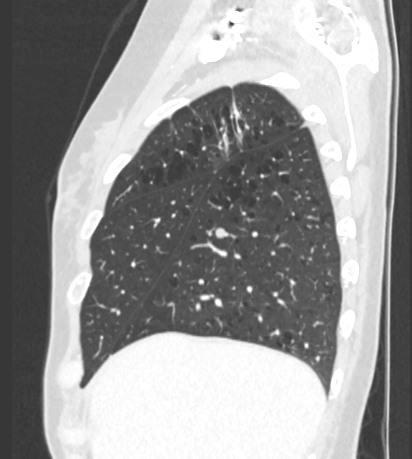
CT of the chest, sagittal reformat, lung window settings.
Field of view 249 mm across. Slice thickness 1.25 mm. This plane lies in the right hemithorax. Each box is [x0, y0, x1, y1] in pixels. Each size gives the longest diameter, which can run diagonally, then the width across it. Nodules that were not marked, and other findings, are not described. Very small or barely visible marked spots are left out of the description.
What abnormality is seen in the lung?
This plane shows a solid nodule of about 6 mm in the right lung.
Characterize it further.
It is dense throughout, with no ground-glass part.
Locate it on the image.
It lies within [217, 229, 224, 238].